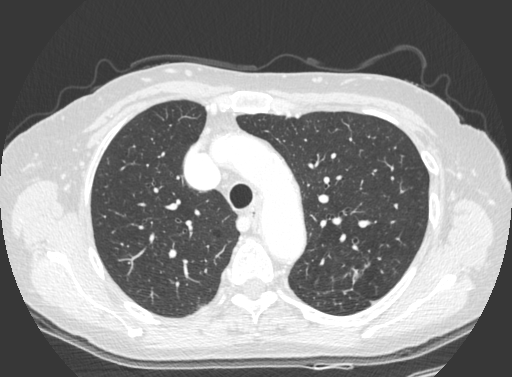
CT of the chest, series of seven axial images, cranial to caudal, lung window settings.
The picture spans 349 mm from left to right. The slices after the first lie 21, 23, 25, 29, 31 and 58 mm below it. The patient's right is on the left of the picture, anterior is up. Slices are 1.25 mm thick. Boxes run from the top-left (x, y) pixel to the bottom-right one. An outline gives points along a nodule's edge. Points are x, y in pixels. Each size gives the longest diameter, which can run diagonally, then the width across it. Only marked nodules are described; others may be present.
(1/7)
No nodule is marked on this slice.
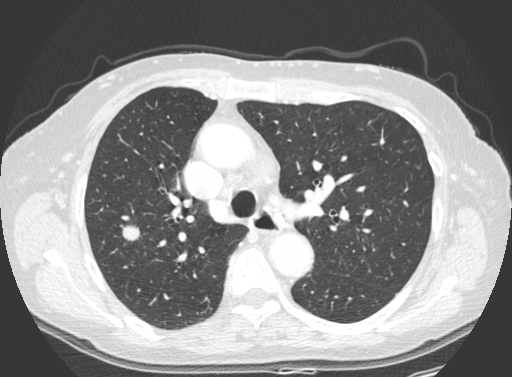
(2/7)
Solid nodule in the right lung, about 13 by 11 mm. Outline: 123,228 125,238 129,240 135,240 138,238 138,228 132,226 127,226.
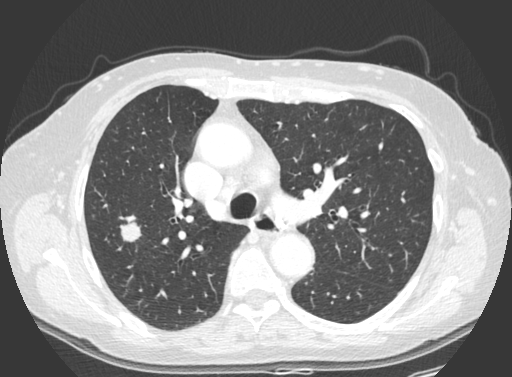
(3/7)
At this level it is about 15 by 14 mm. Its edge follows 135,222 121,226 122,237 127,241 133,241 140,236 140,229.
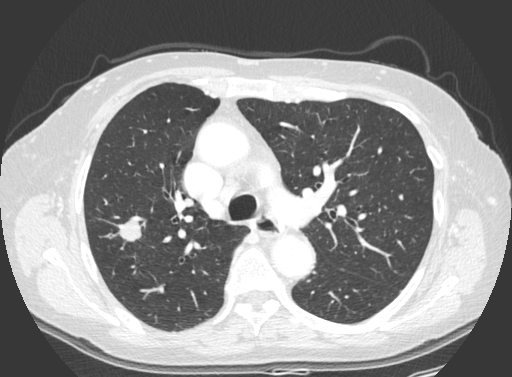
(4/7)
About 16 by 14 mm here. It is dense throughout, with no ground-glass part. Its edge follows 134,220 128,222 120,230 121,237 131,242 135,241 141,236 140,226 137,223 137,221.
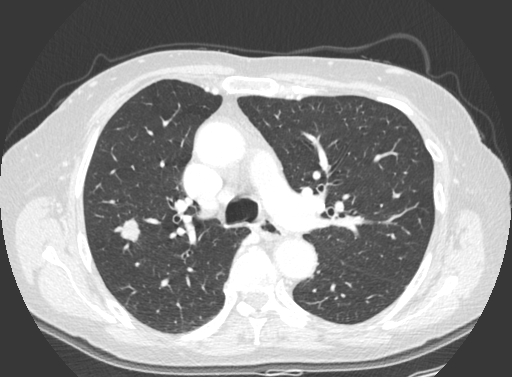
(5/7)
The nodule measures about 15 by 12 mm here. Its edge follows 130,220 126,222 122,231 122,235 124,238 128,238 134,241 137,238 138,230 136,228 137,224 134,220.
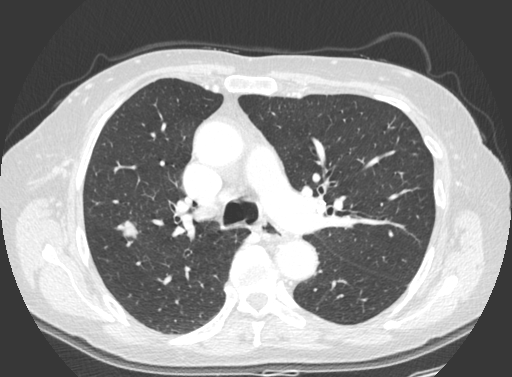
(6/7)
The nodule measures about 11 by 8 mm here. It is larger on the slices above. Position: (126, 222) to (137, 236).
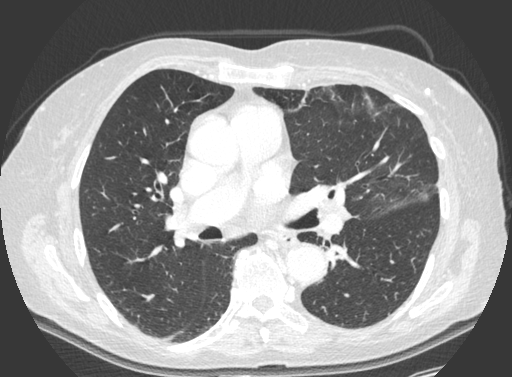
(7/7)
No nodule is recorded at this level.
Impression: Solid nodule in the right lung. It has a volume of about 1.7 mL and a craniocaudal extent of 16 mm.